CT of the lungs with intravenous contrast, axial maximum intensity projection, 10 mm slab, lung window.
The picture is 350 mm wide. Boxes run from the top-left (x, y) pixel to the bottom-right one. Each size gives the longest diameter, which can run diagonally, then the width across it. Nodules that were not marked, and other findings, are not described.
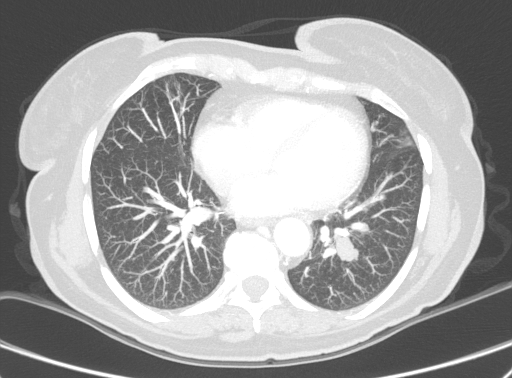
A solid nodule is seen in the left lung, posteriorly; it measures about 2.0 x 1.4 cm on this projection. Its bounding box is (336, 236) to (358, 262).